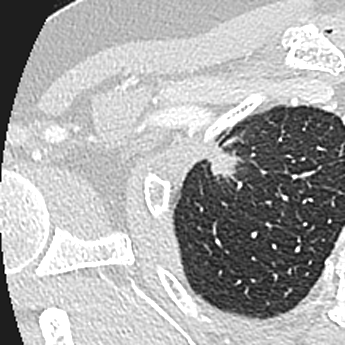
Chest CT, eight enlarged axial slices from top to bottom, lung window.
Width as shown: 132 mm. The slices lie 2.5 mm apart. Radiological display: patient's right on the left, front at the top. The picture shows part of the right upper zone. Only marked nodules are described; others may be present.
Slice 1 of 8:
There is a solid lung nodule in the upper zone of the right lung, measuring about 12 by 11 mm. This slice passes near its upper edge.
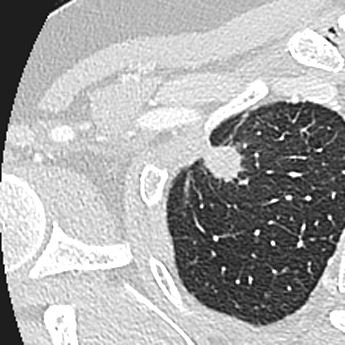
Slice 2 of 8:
At this level it is about 16 by 14 mm.
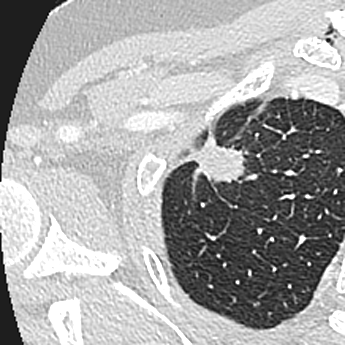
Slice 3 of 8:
At this level it is about 21 by 17 mm. It is of uniform soft-tissue density and hides the vessels within it.
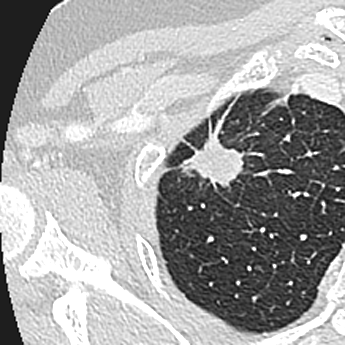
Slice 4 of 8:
The lung nodule measures about 21 by 19 mm here.
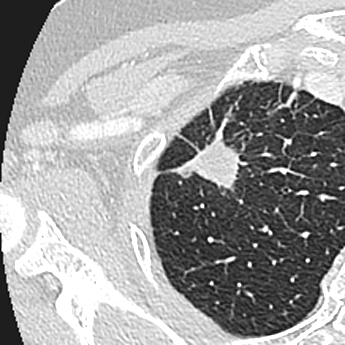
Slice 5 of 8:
About 23 by 19 mm here.
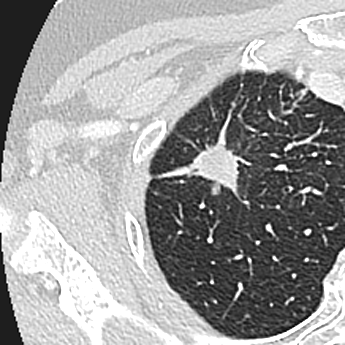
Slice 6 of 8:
About 19 by 16 mm here.
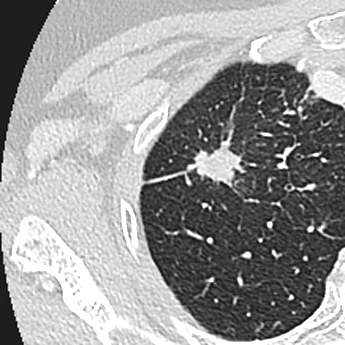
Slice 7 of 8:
At this level it is about 17 by 14 mm.
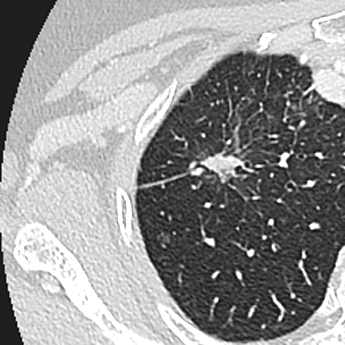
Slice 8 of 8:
At this level it is about 12 by 8 mm. It is larger on the slices above.
IMPRESSION: Solid lung nodule in the right upper lung. It measures 23 by 19 mm on its widest slice and 21 mm from top to bottom, volume about 3.5 mL.